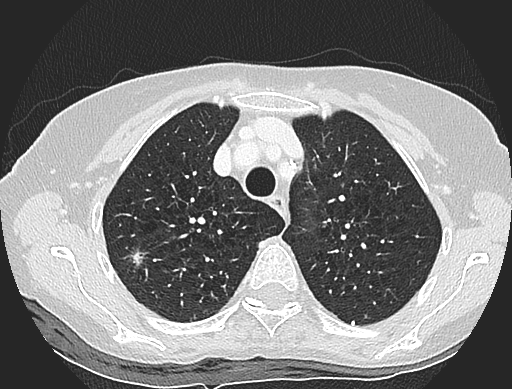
CT of the lungs, axial image, lung window (level -500, width 1500 HU).
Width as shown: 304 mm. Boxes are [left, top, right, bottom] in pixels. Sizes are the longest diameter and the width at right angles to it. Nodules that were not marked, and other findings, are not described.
Lung nodule in the right upper lung, subpleural, about 0.9 x 0.7 cm. Position: [131, 251, 143, 266].